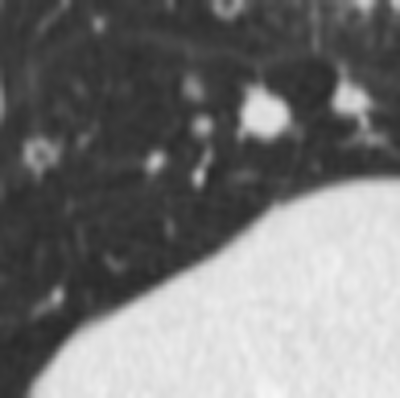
Thoracic CT, magnified coronal reconstruction, lung window.
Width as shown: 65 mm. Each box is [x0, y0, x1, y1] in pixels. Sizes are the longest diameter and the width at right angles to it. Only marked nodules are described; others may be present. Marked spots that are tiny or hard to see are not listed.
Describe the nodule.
Rounded solid nodule in the lung, about 1.0 x 0.9 cm.
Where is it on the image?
Location on the image: [236, 86, 291, 134].